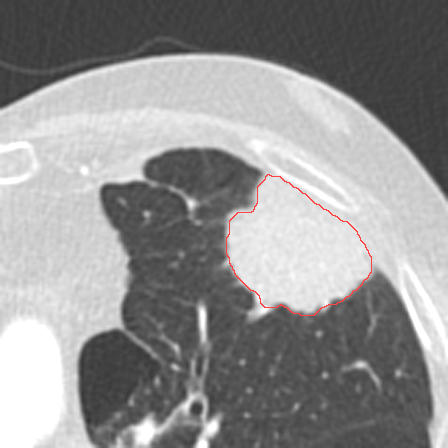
CT of the chest, axial slice, magnified, lung window settings.
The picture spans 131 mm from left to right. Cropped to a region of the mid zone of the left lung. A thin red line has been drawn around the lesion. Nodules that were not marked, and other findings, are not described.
Findings: A solid mass is seen in the left mid lung, against the costal pleura; it measures about 4.3 x 3.6 cm on this slice.